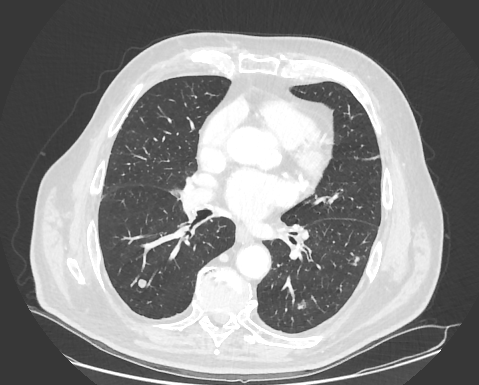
Chest CT with intravenous contrast, transverse slice at the level of the middle lung zones, lung window settings.
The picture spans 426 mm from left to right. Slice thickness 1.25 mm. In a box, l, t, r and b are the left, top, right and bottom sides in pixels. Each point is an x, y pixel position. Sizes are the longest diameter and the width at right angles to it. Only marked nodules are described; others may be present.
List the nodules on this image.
There are three pulmonary nodules on this slice. (1) 9 by 7 mm solid pulmonary nodule in the right mid zone, posteriorly, within l=138, t=280, r=146, b=288. (2) Pulmonary nodule, 6 by 4 mm, in the left mid zone, posterior, at (303, 303). (3) Pulmonary nodule, 4 mm, in the left mid zone, at (357, 259).